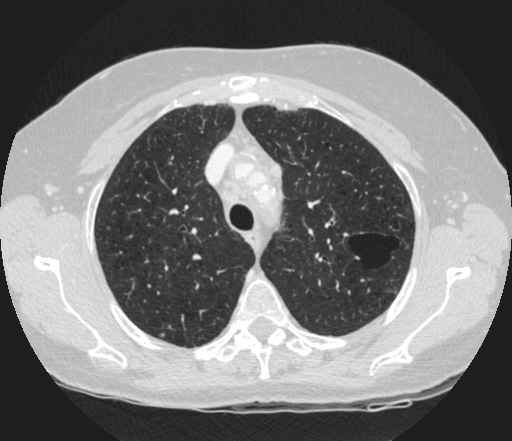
Chest CT with intravenous contrast, six axial slices from top to bottom, lung window.
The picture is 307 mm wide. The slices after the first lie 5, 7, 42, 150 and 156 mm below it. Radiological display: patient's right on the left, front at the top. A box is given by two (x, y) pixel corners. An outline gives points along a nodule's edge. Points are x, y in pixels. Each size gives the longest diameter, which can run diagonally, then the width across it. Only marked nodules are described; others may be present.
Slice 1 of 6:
A nodule is seen in the upper zone of the right lung, posteriorly, subpleural; it measures about 3 mm on this slice. Location on the image: (163, 335).
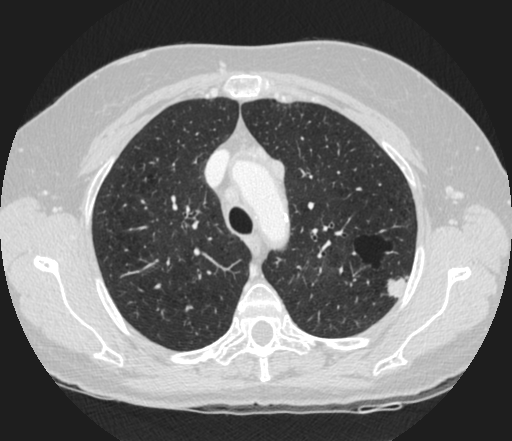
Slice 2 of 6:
There is a solid nodule in the upper zone of the left lung, posterior, measuring about 13 x 12 mm. Its edge follows (404, 279) (401, 279) (398, 282) (388, 281) (388, 290) (390, 295) (397, 298) (400, 297) (406, 283).
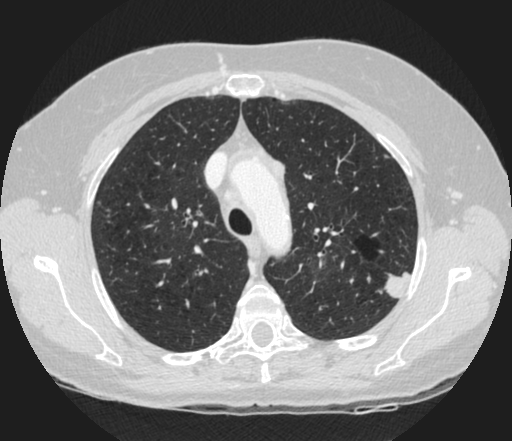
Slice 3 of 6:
A solid nodule is seen in the left upper zone, posterior; it measures about 18 x 14 mm on this slice. Its edge follows (411, 275) (405, 273) (400, 278) (390, 276) (385, 288) (391, 296) (401, 297) (408, 285).
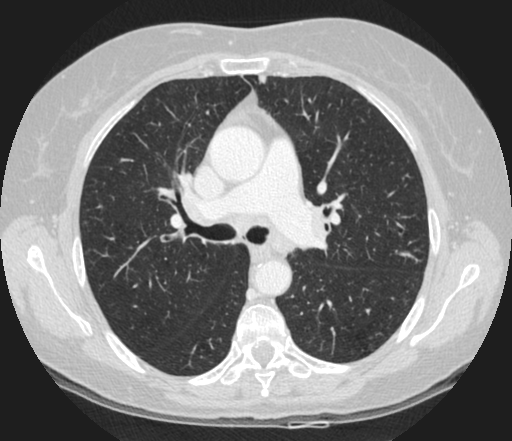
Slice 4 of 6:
Solid lesion in the lung, anteriorly, about 4 mm. Position: (262, 78).
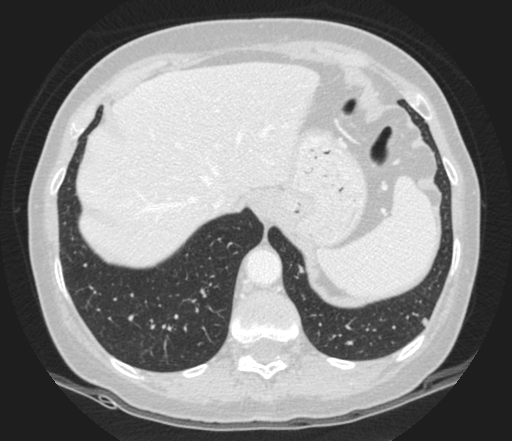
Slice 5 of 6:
A nodule is seen in the lower zone of the left lung, posterior, abutting the pleura; it measures about 5 x 3 mm on this slice. Location on the image: (425, 321).
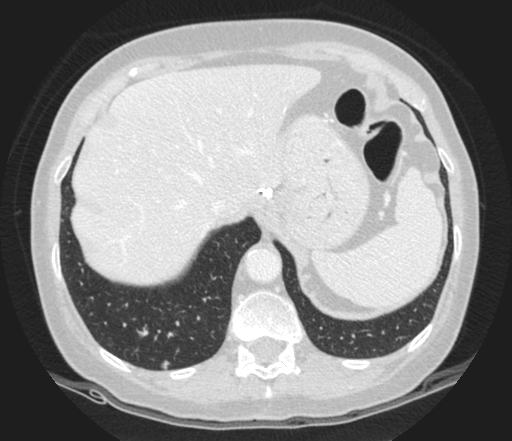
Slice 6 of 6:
There is a nodule in the right lower lobe, posteriorly, measuring about 4 mm. Position: (163, 362)-(169, 368).
Impression: These slices show multiple nodules in both lungs.